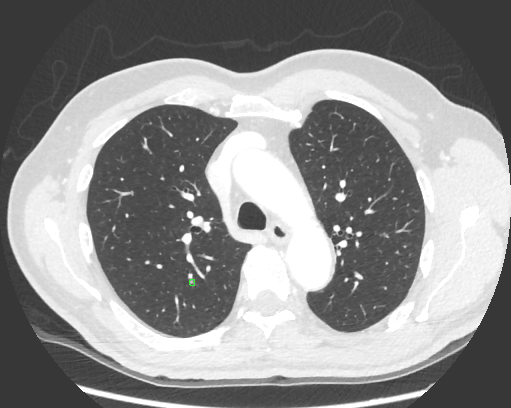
CT of the chest with intravenous contrast, transverse slice, lung window (level -600, width 1500 HU).
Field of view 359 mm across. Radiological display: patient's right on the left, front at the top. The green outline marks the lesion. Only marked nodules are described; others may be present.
{"findings": "This slice shows a nodule of about 3 mm in the right upper zone, posteriorly, away from the chest wall.", "impression": "Nodule in the right upper zone, 3 mm."}